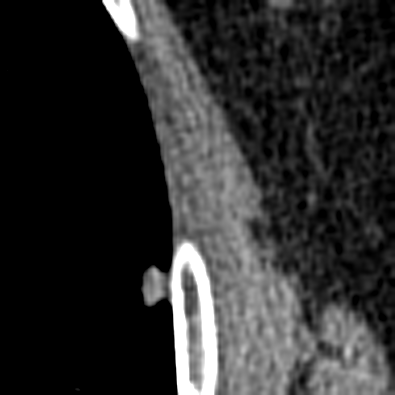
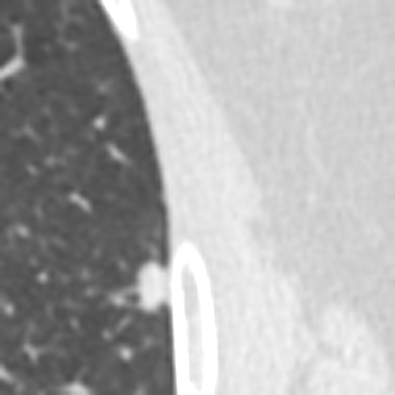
CT of the lungs, targeted transverse slice, mediastinal window, then lung window.
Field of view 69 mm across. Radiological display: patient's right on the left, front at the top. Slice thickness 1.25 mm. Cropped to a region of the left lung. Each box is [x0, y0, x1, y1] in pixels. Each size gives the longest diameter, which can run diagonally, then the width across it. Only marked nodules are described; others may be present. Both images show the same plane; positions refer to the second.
- Findings: Solid nodule in the left lung, against the costal pleura, about 0.9 x 0.6 cm.
- Position: [141, 262, 169, 311].
- Impression: Left lung: solid nodule, mean diameter 0.7 cm.